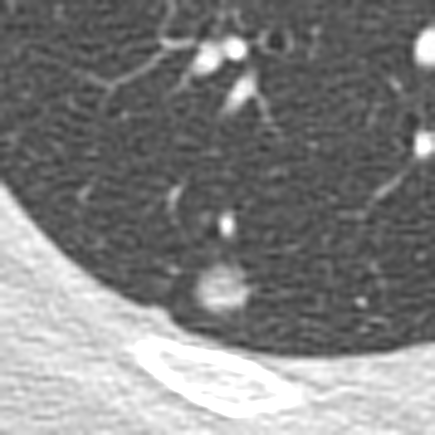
Thoracic CT, axial image, magnified, lung window (level -600, width 1600 HU).
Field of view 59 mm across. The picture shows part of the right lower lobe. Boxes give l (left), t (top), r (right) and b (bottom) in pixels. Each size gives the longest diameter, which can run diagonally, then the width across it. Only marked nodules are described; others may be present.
{"findings": "A solid nodule is seen in the right lower lobe; it measures about 8 by 6 mm on this slice.", "position": "l=196, t=269, r=253, b=312."}